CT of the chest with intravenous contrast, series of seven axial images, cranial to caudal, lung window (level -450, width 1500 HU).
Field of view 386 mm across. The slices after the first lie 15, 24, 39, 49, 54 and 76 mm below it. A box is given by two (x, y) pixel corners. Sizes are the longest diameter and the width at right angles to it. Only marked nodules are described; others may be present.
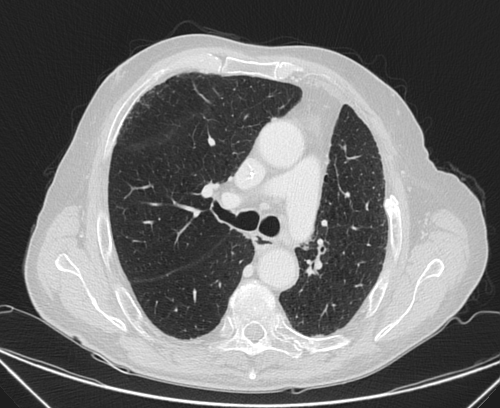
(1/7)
No nodule is marked on this slice.
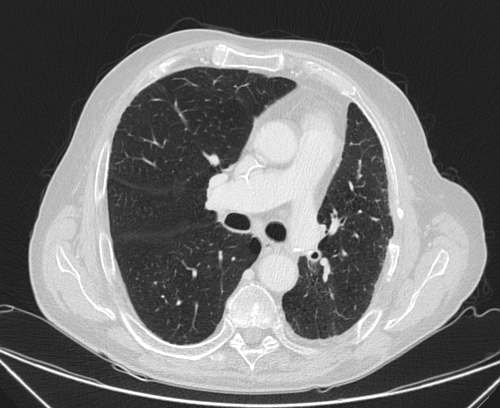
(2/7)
No marked nodule on this slice.
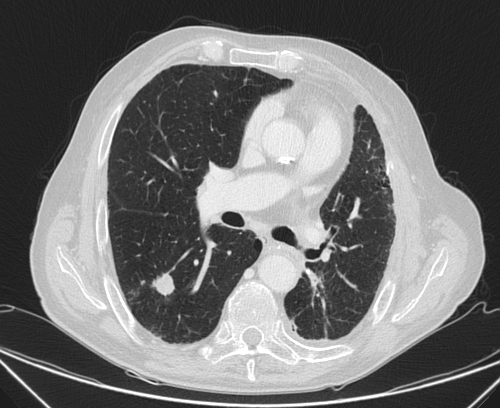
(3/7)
This slice shows a solid mass of about 19 by 18 mm in the right mid zone, posterior. It is larger on the slices below. It lies within (151, 272)-(174, 296).
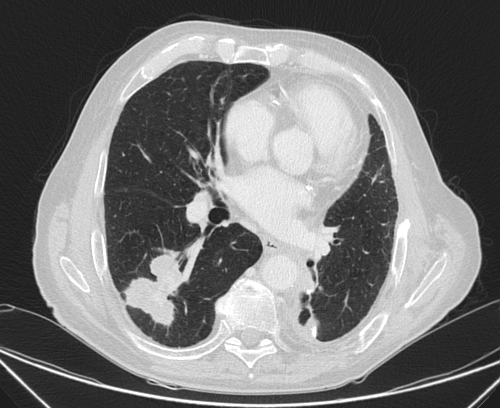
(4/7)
An irregularly shaped solid mass is seen in the right mid lung, posteriorly, subpleural; it measures about 54 by 44 mm on this slice. Its bounding box is (126, 256)-(181, 325).
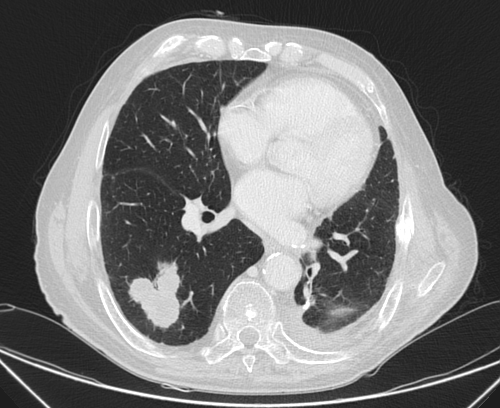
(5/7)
There is a solid mass in the right mid zone, posterior, peripheral, measuring about 53 by 42 mm. It lies within (128, 261)-(180, 328).
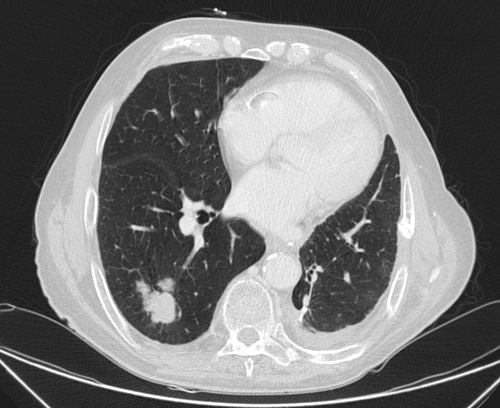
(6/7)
Solid mass in the right mid zone, posterior, about 44 by 35 mm. It lies within (137, 276)-(177, 322).
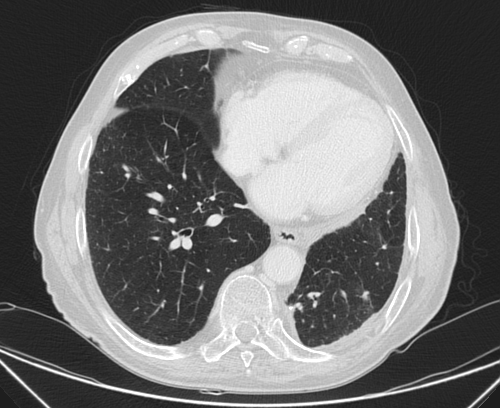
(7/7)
No nodule is marked on this slice.
Summary: Solid mass in the mid zone of the right lung, up to 54 mm on these images.